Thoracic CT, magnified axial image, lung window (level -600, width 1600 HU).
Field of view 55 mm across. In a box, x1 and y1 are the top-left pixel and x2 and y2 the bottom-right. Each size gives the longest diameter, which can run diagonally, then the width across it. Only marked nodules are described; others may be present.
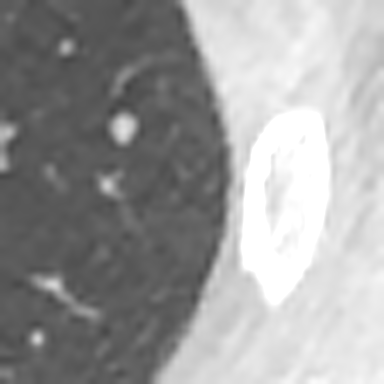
Description: Nodule in the lung, about 0.5 x 0.4 cm. Position: x1=110 y1=117 x2=143 y2=147.